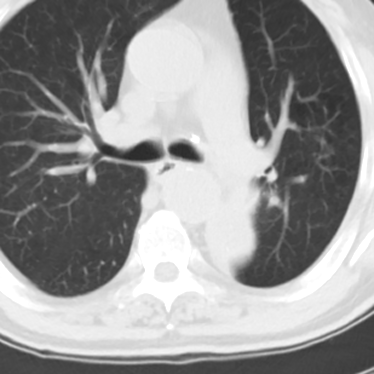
Chest CT, series of five enlarged axial images, cranial to caudal, lung window.
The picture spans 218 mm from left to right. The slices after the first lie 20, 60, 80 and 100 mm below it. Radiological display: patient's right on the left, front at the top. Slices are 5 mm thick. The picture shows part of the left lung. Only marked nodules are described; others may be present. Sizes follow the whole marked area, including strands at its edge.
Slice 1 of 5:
A solid lung mass is seen in the left lung; it measures about 54 x 31 mm on this slice.
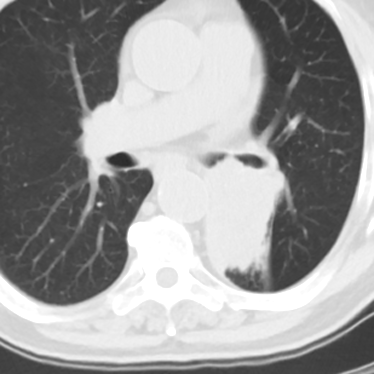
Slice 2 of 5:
Solid lung mass in the left lung, about 73 x 56 mm. It is dense throughout, with no ground-glass part.
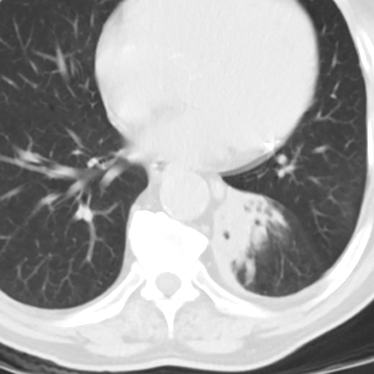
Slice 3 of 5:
Solid lung mass in the left lung, about 60 x 46 mm.
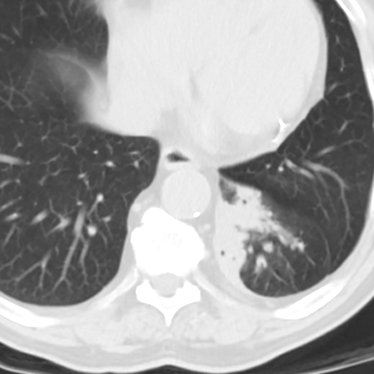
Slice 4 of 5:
Irregularly shaped solid lung mass in the left lung, about 68 x 53 mm.
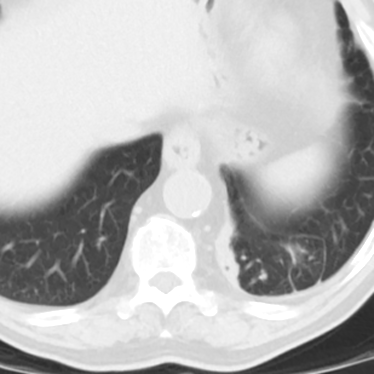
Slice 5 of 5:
An elongated opacity is seen in the left lung; it measures about 45 x 13 mm on this slice.
Summary: Solid lung mass in the left lung, up to 73 mm on these images.